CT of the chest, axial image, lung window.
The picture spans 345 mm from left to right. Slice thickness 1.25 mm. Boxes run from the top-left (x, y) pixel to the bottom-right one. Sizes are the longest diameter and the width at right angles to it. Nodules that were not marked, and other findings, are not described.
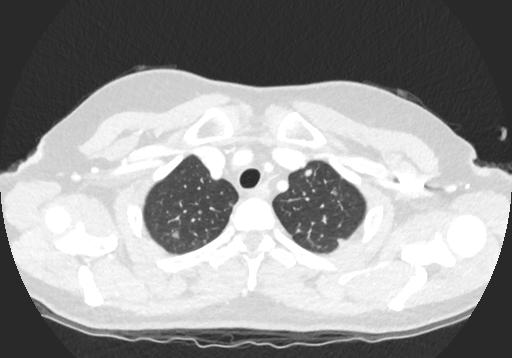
{"findings": "Three nodules are seen on this slice. (1) 5 mm nodule in the right apical zone, posterior, within (173, 231) to (179, 238). (2) 6 mm nodule in the left apical lung, anteriorly, peripheral, within (305, 170) to (312, 176). (3) Nodule, 5 x 3 mm, in the apical zone of the left lung, posterior, within (338, 238) to (344, 243).", "impression": "Three pulmonary nodules in both lungs, the largest 6 mm on this slice."}